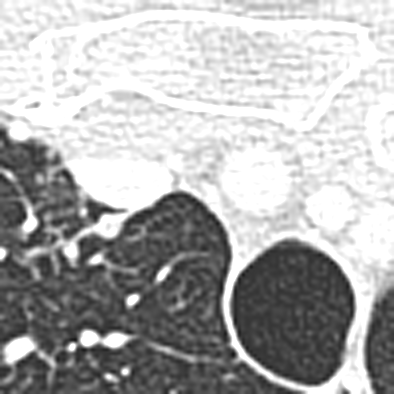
Thoracic CT, magnified axial slice, lung window settings.
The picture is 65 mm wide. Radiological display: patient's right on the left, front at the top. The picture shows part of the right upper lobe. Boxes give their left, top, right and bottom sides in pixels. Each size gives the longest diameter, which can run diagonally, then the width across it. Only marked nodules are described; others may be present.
This slice shows a lesion of about 5 mm in the right upper lobe, against the mediastinum or hilum. Its bounding box is left=99, top=213, right=125, bottom=239.